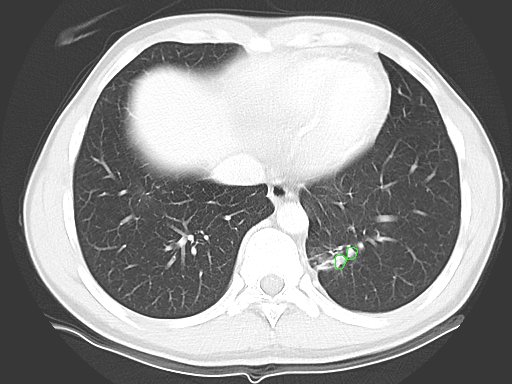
CT of the lungs, axial slice at the level of the lower lung zones, lung window (level -600, width 1500 HU).
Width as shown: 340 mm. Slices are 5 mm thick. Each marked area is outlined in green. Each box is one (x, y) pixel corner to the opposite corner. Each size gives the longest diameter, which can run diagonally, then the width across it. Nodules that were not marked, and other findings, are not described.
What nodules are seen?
This slice shows two pulmonary nodules. (1) Solid nodule, 8 mm, in the left lower lobe, posteriorly, within (336, 256) to (345, 267). (2) 8 x 6 mm solid nodule in the left lower lobe, posteriorly, surrounded by aerated lung, within (348, 248) to (356, 258).